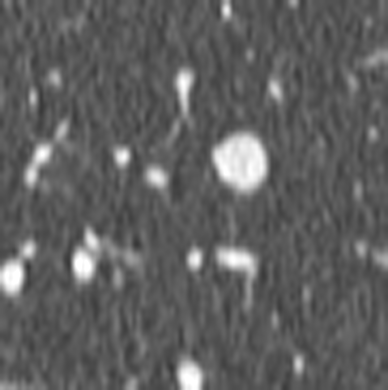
Chest CT, enlarged sagittal reformatted image, lung window (level -600, width 1600 HU).
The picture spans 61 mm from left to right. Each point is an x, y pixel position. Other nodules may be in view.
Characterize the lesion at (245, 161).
Round solid nodule, about 1.1 x 1.0 cm.